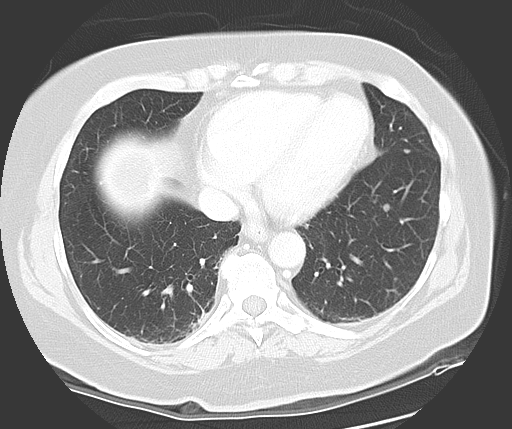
Thoracic CT, contrast-enhanced, series of seven axial images, cranial to caudal, lung window (level -600, width 1500 HU).
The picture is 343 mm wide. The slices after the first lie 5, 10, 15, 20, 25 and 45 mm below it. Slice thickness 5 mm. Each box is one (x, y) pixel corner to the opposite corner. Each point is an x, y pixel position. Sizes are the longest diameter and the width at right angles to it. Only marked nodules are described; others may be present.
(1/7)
Three nodules are seen on this slice. (1) Pulmonary nodule, 3 mm, in the lower zone of the left lung, at (374, 201). (2) 7 by 5 mm pulmonary nodule in the left lower zone, away from the chest wall, within (383, 203) to (390, 213). (3) 5 mm pulmonary nodule in the left lower zone, anteriorly, within (404, 150) to (411, 154).
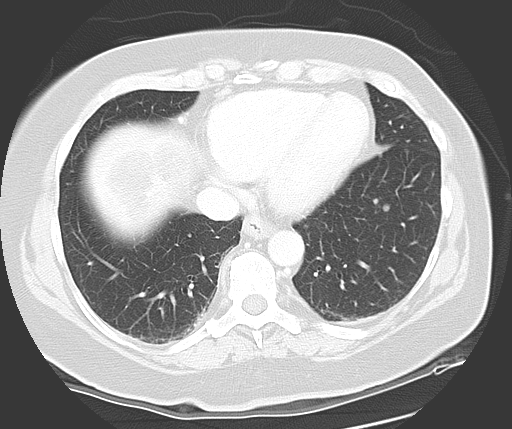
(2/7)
This slice shows two pulmonary nodules. (1) 4 mm pulmonary nodule in the lower zone of the left lung, surrounded by aerated lung, at (376, 201). (2) Pulmonary nodule, 6 mm, in the left lower lung, away from the chest wall, within (383, 204) to (390, 212).
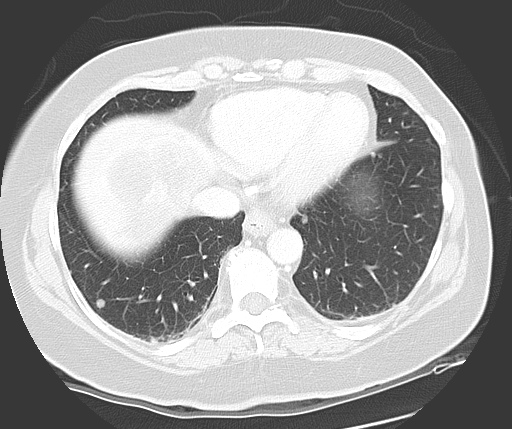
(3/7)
There are four pulmonary nodules on this slice. (1) Pulmonary nodule, 7 mm, in the right lower zone, posteriorly, close to the pleura, within (97, 299) to (106, 309). (2) Pulmonary nodule, 7 by 5 mm, in the right lower lung, posterior, in contact with the chest wall pleura, within (150, 336) to (158, 343). (3) Pulmonary nodule, 6 mm, in the left lower lung, within (302, 215) to (309, 224). (4) 4 mm pulmonary nodule in the left lower zone, at (373, 155).
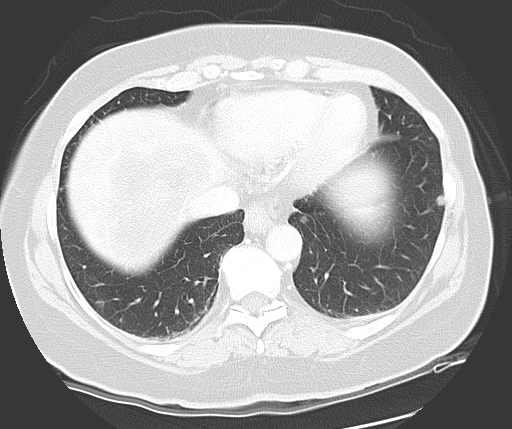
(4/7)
Two nodules are seen on this slice. (1) Pulmonary nodule, 5 mm, in the left lower lung, within (301, 217) to (308, 223). (2) Pulmonary nodule, 8 mm, in the left lower zone, abutting the pleura, within (434, 195) to (444, 206).
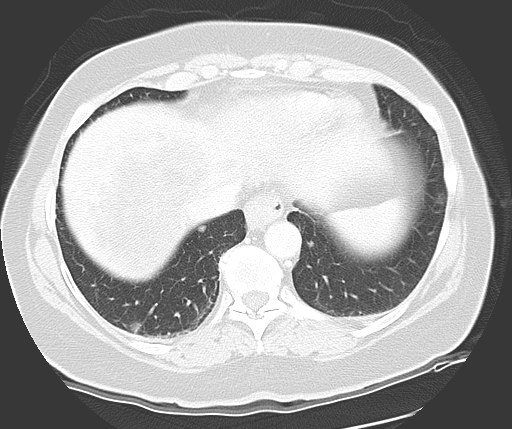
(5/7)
There are three pulmonary nodules on this slice. (1) Solid pulmonary nodule, 7 mm, in the right lower lobe, posterior, within (131, 323) to (141, 332). (2) Pulmonary nodule, 7 mm, in the lower zone of the right lung, within (198, 225) to (207, 233). (3) 6 mm pulmonary nodule in the lower zone of the left lung, within (308, 241) to (315, 248).
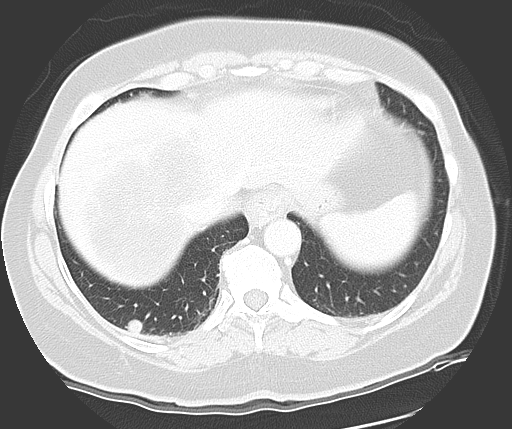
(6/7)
A rounded solid pulmonary nodule is seen in the right lower lobe, posteriorly, in contact with the chest wall pleura; it measures about 12 by 11 mm on this slice. It is dense throughout, with no ground-glass part. Location on the image: (126, 320) to (142, 333).
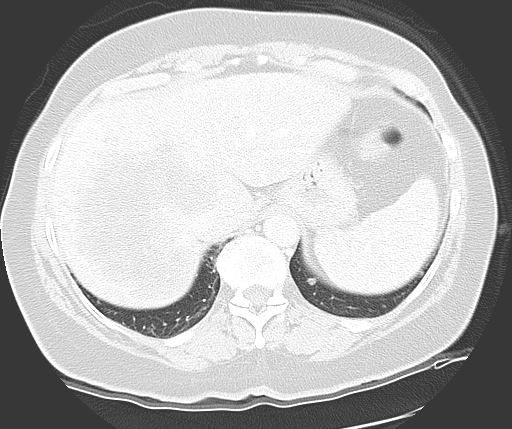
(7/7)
A pulmonary nodule is seen in the left lower zone; it measures about 7 by 5 mm on this slice. Location on the image: (306, 279) to (316, 285).
Impression: Multiple pulmonary nodules in both lungs.